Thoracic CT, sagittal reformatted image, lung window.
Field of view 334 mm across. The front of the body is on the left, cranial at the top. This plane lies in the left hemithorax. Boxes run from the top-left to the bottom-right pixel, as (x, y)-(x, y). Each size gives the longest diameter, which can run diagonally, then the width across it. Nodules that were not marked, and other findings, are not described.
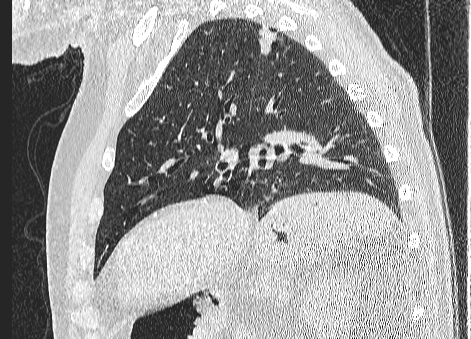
FINDINGS: There is a solid nodule in the left lung, measuring about 13 x 11 mm. It lies within (259, 39)-(272, 54).
Summary: 13 mm solid nodule in the left lung.